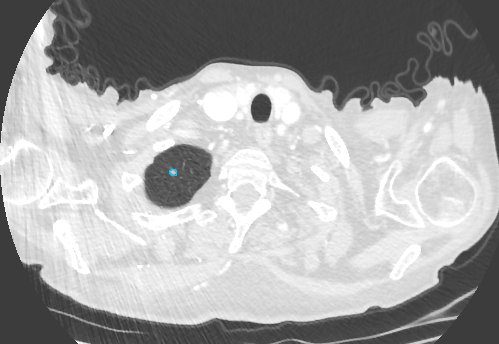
CT of the chest, axial slice, lung window (level -600, width 1600 HU).
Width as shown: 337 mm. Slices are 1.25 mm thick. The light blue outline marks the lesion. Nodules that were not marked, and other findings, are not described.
- Findings: There is a nodule in the right lung, measuring about 4 mm.
- Impression: 4 mm nodule in the right lung.